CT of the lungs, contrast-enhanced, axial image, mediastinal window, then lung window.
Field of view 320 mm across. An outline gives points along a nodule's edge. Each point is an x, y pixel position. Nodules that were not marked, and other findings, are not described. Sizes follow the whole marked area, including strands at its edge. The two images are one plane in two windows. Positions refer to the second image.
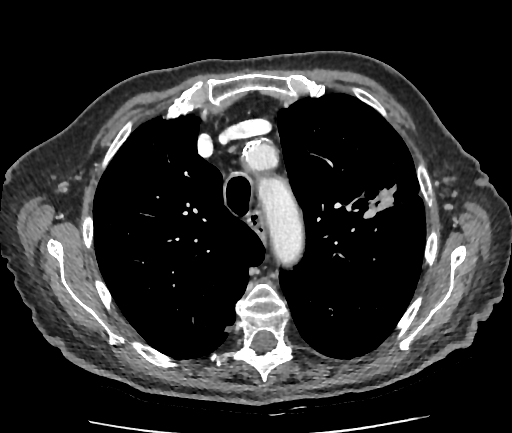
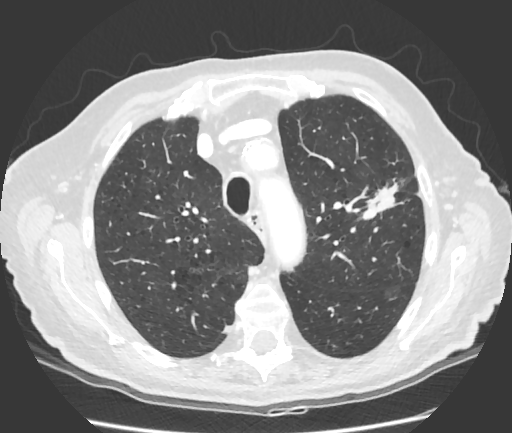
This slice shows a solid nodule of about 29 by 14 mm in the left upper lobe. On the soft-tissue window it remains visible, about 60 HU. Outline: 395,184 388,190 384,188 374,199 368,201 370,203 369,208 364,213 364,218 372,217 377,211 393,205 392,194 396,189.